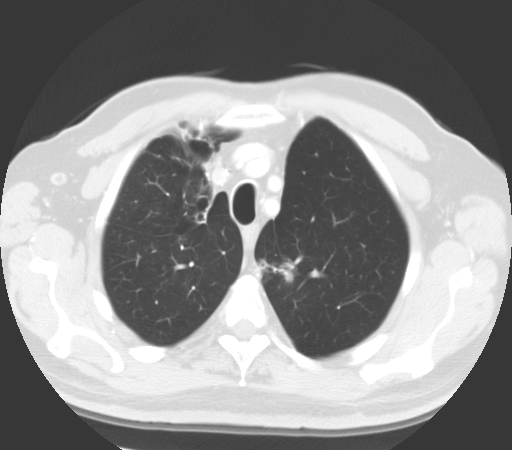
Thoracic CT, contrast-enhanced, five axial slices from top to bottom, lung window settings.
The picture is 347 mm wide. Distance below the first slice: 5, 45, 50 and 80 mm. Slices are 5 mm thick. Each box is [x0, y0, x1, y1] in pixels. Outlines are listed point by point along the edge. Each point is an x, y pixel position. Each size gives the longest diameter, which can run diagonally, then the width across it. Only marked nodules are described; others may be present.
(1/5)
There is a solid nodule in the left upper lobe, measuring about 0.9 x 0.8 cm. Position: [285, 271, 294, 282].
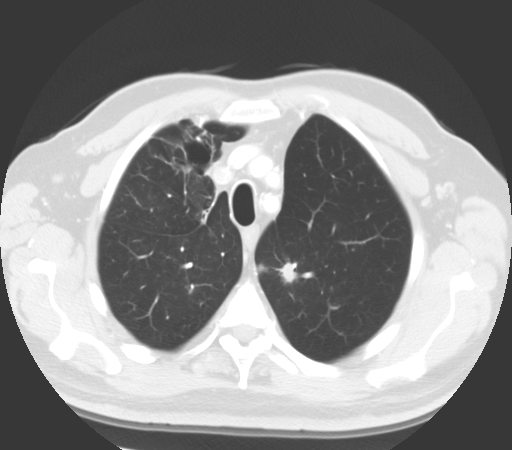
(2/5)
There is a solid nodule in the left upper lobe, away from the chest wall, measuring about 1.3 x 1.2 cm. Its outline runs through 287,264 281,269 281,275 285,281 292,282 298,278 298,274 293,271 291,264.
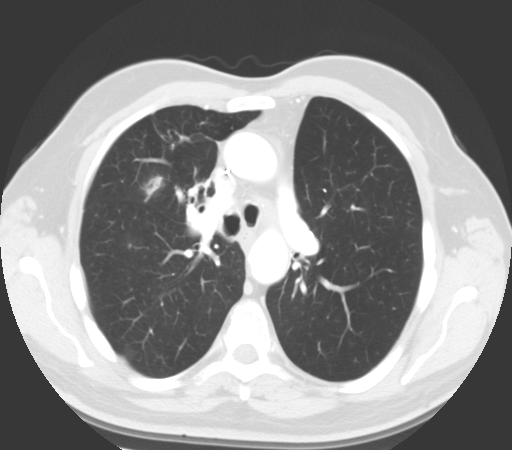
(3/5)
This slice shows a nodule of about 1.7 x 1.0 cm in the right lung. Its outline runs through 163,175 156,176 146,185 145,192 147,194 153,193 164,186.
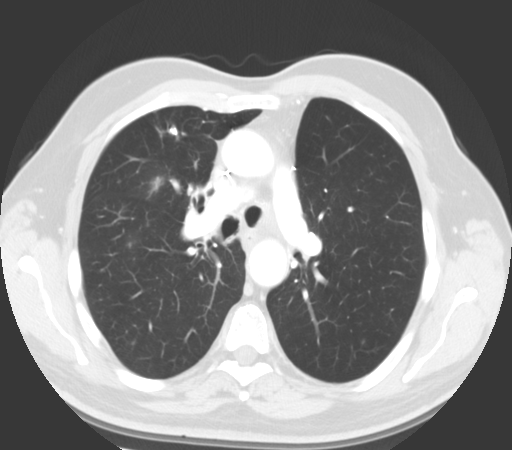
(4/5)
Nodule in the right lung, about 1.4 x 1.0 cm. Outline: 163,177 154,176 149,180 150,193 158,190 164,182.
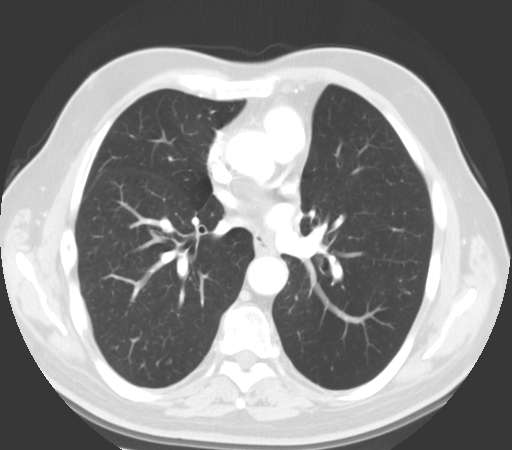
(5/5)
No marked nodule on this slice.
Summary: Two nodules are seen on these slices, one in each lung.